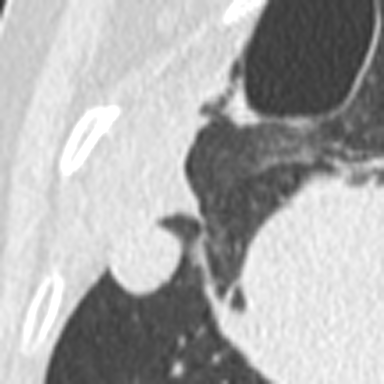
Thoracic CT, magnified sagittal reformatted image, lung window settings.
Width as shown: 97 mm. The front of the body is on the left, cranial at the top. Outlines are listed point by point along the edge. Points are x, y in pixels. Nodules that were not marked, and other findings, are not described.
Description: Solid nodule in the lung, about 1.7 x 1.6 cm. It is dense throughout, with no ground-glass part. Outline: (126, 234) (115, 246) (116, 264) (123, 282) (138, 292) (158, 287) (176, 266) (176, 242) (168, 234).